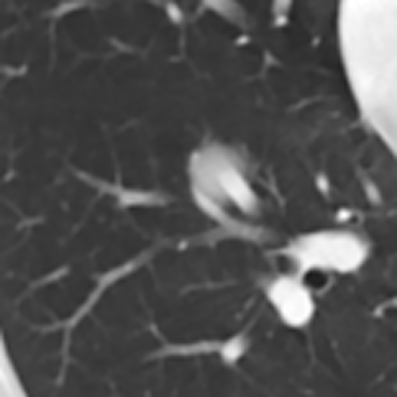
CT of the chest, enlarged transverse slice, lung window.
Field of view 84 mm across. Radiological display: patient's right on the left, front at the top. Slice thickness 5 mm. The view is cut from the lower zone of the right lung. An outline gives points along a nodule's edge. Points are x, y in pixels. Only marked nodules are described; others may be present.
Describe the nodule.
This slice shows a solid pulmonary nodule of about 14 x 13 mm in the right lower lung.
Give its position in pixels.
Its edge follows 210,144 194,155 190,177 199,194 223,206 245,188 248,158 225,145.